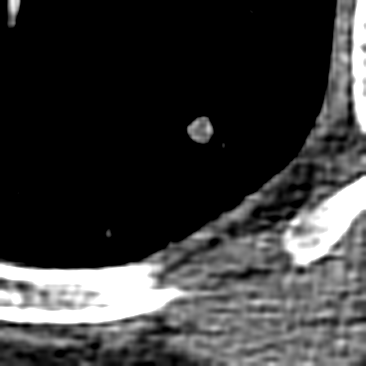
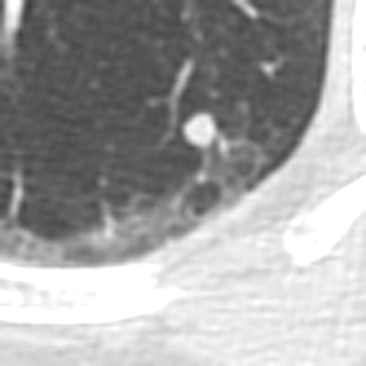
Chest CT, axial image, magnified, shown in a soft-tissue window and a lung window.
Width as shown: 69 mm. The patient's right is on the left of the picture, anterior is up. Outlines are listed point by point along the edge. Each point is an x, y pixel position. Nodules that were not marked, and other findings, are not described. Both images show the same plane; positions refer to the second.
{"findings": "This slice shows a solid nodule of about 6 mm in the lung, away from the chest wall.", "appearance": "It is dense throughout, with no ground-glass part.", "position": "Its outline runs through 200,115 186,135 191,144 213,144 215,122 209,115.", "impression": "6 mm solid nodule in the lung."}